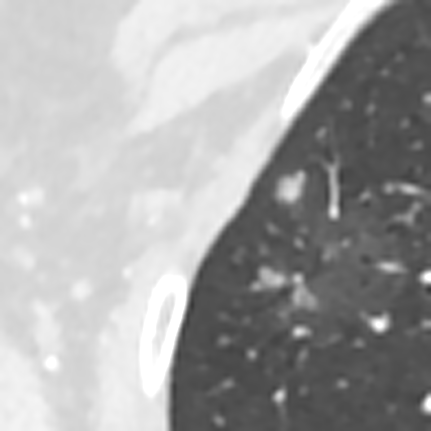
Thoracic CT, magnified axial slice, lung window settings.
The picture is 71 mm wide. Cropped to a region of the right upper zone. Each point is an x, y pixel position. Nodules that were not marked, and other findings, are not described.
This slice shows a solid lesion of about 4 mm in the right upper lung. This slice passes near its lower edge. Position: (291, 192).